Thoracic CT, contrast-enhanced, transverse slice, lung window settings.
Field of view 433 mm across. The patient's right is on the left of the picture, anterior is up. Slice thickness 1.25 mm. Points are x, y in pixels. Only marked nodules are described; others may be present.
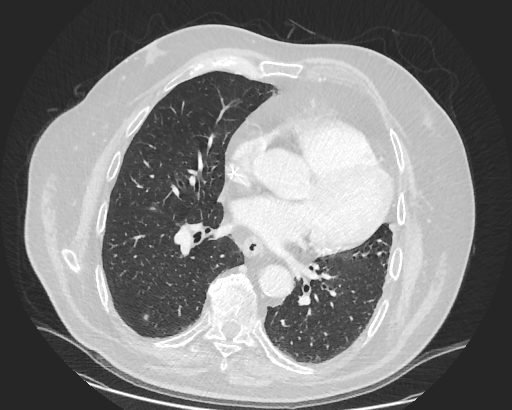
FINDINGS: This slice shows two pulmonary nodules. (1) Pulmonary nodule, 4 mm, in the right lung, posteriorly, at (146, 316). (2) Solid pulmonary nodule, 3 mm, in the right lung, at (152, 208).
Summary: Two pulmonary nodules in the right lung, the largest 4 mm on this slice.